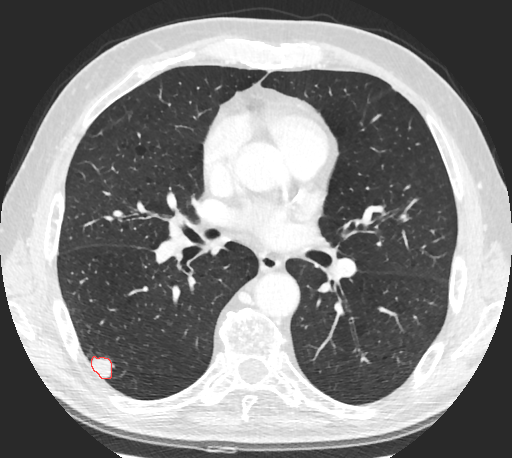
CT of the lungs with intravenous contrast, axial image, lung window settings.
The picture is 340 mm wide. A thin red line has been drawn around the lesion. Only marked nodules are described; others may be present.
Description: Solid nodule in the right lung, posteriorly, abutting the pleura, about 1.7 x 1.2 cm.